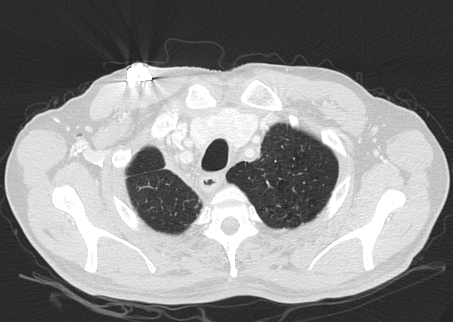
CT of the chest, five axial slices from top to bottom, lung window settings.
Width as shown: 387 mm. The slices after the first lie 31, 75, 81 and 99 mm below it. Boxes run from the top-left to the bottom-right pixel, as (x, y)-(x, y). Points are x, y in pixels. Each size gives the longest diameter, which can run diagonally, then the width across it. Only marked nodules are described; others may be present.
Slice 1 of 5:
No nodule is recorded at this level.
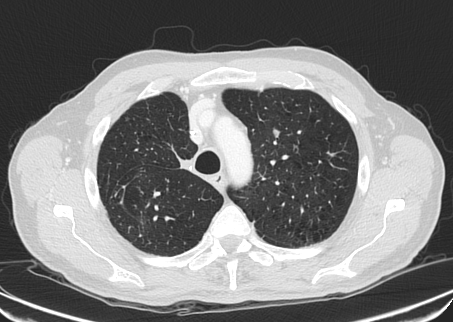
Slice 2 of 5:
There is a solid nodule in the left upper zone, anterior, measuring about 0.8 x 0.6 cm. This slice passes near its lower edge. It lies within (273, 128)-(280, 137).
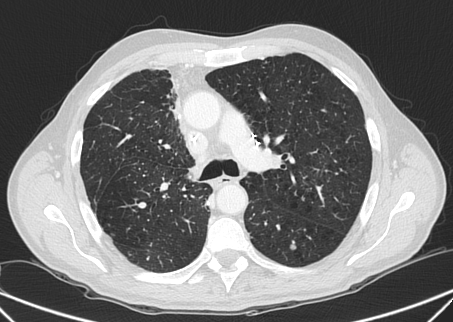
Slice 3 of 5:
A solid nodule is seen in the left lung, posteriorly; it measures about 0.7 x 0.6 cm on this slice. It lies within (290, 244)-(297, 250).
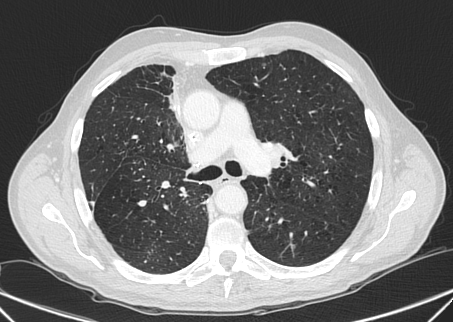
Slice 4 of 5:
A solid nodule is seen in the left lung, posterior; it measures about 0.6 x 0.4 cm on this slice. Location on the image: (294, 247).
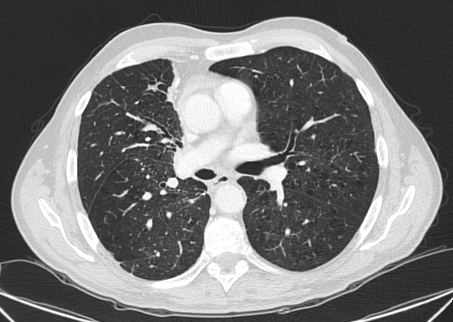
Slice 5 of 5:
No marked nodule on this slice.
Impression: These slices show two nodules in the left lung.